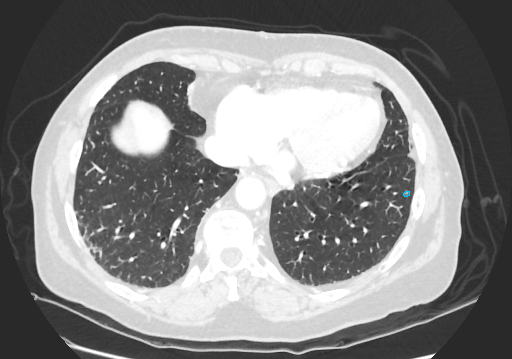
CT of the chest, transverse slice, lung window settings.
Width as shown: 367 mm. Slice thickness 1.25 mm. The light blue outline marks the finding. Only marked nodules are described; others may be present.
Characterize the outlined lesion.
This slice shows a lung nodule of about 4 by 2 mm in the lower zone of the left lung.